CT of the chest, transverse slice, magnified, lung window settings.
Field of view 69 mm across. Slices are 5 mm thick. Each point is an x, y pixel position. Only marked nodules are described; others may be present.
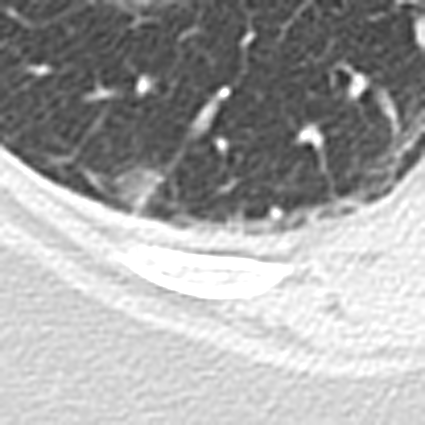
On this image: A solid nodule is seen in the lung; it measures about 0.8 x 0.7 cm on this slice. Position: (141, 191).